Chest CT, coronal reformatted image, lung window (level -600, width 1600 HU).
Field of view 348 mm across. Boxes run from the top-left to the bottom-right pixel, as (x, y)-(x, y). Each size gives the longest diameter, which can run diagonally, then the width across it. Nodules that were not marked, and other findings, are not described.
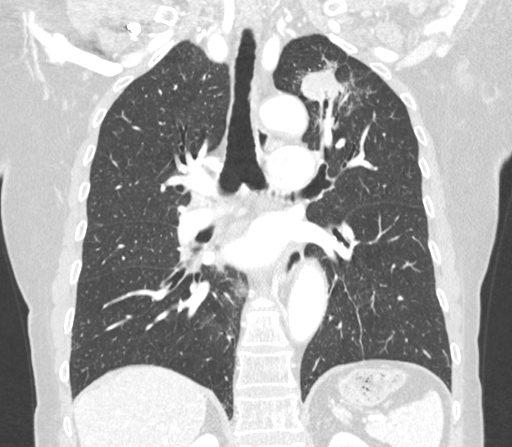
FINDINGS: Solid lung mass in the upper zone of the left lung, about 2.9 x 2.4 cm. It is of uniform soft-tissue density and hides the vessels within it. It lies within (302, 69)-(343, 99).